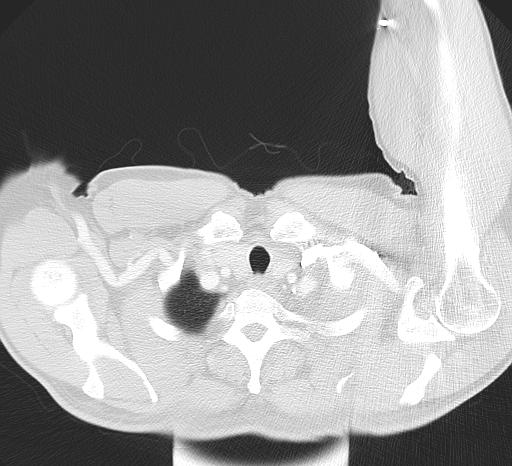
CT of the lungs with intravenous contrast, seven axial slices from top to bottom, lung window settings.
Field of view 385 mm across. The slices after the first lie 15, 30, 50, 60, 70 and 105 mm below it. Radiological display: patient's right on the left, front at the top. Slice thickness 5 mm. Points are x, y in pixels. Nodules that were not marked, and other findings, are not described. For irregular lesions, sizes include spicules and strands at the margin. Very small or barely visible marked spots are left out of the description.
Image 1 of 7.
No nodule is recorded at this level.
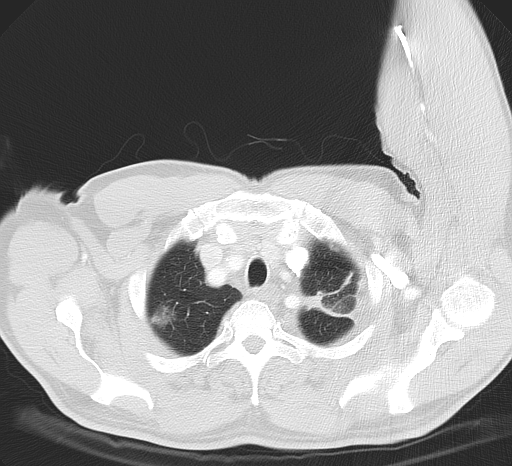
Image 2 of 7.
A round nodule is seen in the lung; it measures about 19 by 17 mm on this slice. It lies at (164, 315).
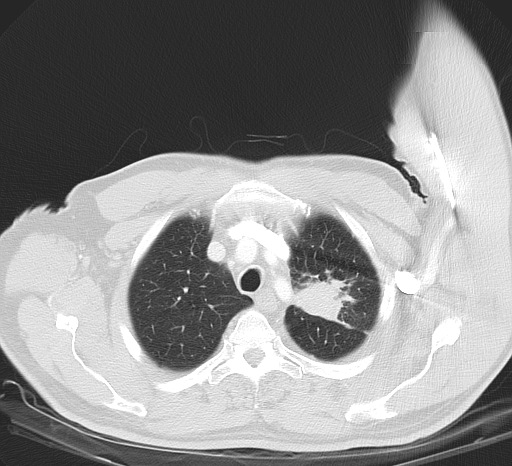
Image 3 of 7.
Solid mass in the left upper lobe, about 44 by 32 mm. Location on the image: (322, 300).
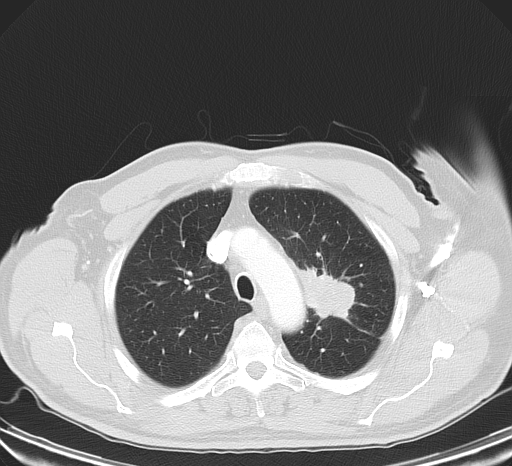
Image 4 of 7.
A solid mass is seen in the left upper lobe, against the mediastinum or hilum; it measures about 49 by 34 mm on this slice. It is of uniform soft-tissue density and hides the vessels within it. Position: (329, 297).
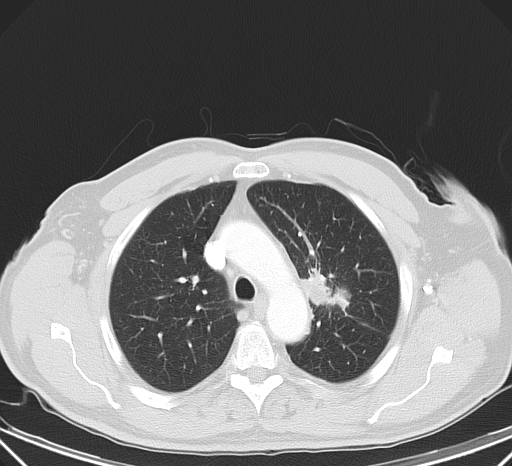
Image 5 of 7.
There is a solid mass in the left upper lobe, measuring about 39 by 22 mm. Location on the image: (315, 287).
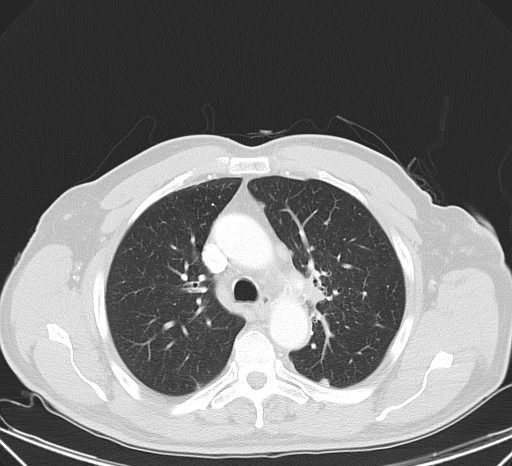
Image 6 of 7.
There is a solid mass in the left upper lobe, measuring about 21 by 14 mm. It lies at (315, 296).
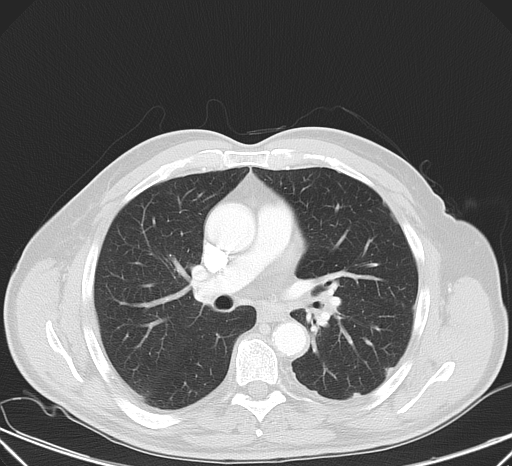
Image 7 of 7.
No nodule is recorded at this level.
Conclusion: Two lesions are seen on these slices.